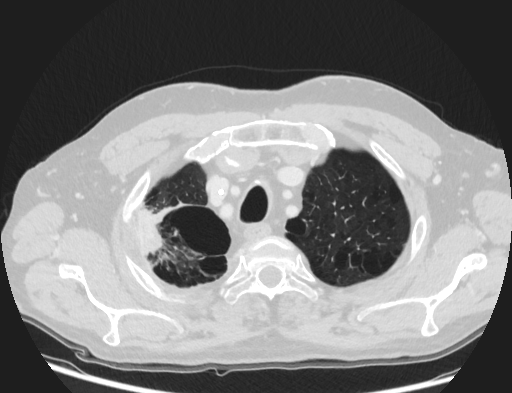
CT of the chest with intravenous contrast, four axial slices from top to bottom, lung window.
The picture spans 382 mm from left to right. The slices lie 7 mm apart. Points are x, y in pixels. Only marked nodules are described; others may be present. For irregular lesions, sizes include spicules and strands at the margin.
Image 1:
A solid mass is seen in the right upper lobe; it measures about 55 x 39 mm on this slice. Location on the image: (150, 241).
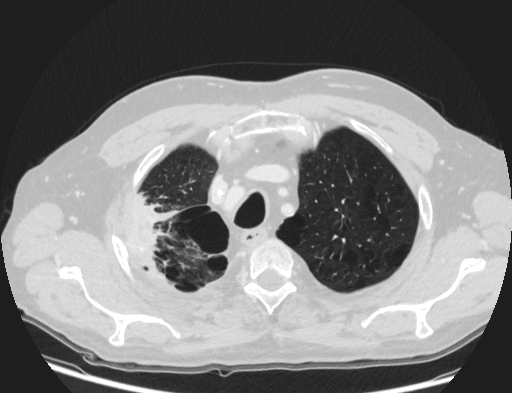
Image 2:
An irregularly shaped solid mass is seen in the right upper lobe, in contact with the chest wall pleura; it measures about 70 x 45 mm on this slice. Position: (142, 240).
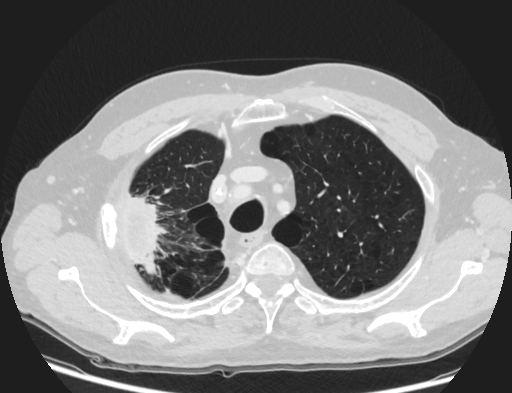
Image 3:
This slice shows a lobulated or irregular solid mass of about 64 x 33 mm in the right upper lobe, in contact with the chest wall pleura. Location on the image: (140, 230).
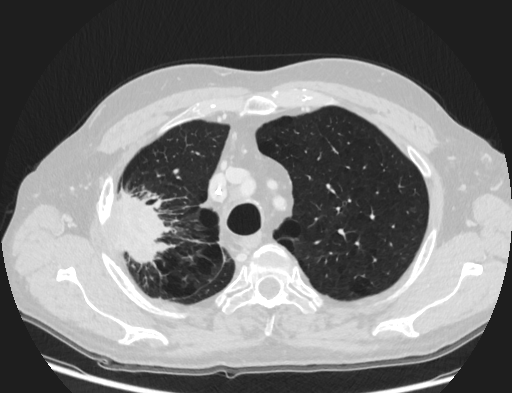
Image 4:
This slice shows an irregular solid mass of about 58 x 42 mm in the right upper lobe, abutting the pleura. It is dense throughout, with no ground-glass part. It lies at (136, 225).
IMPRESSION: Solid mass in the right upper lobe, up to 70 mm on these images.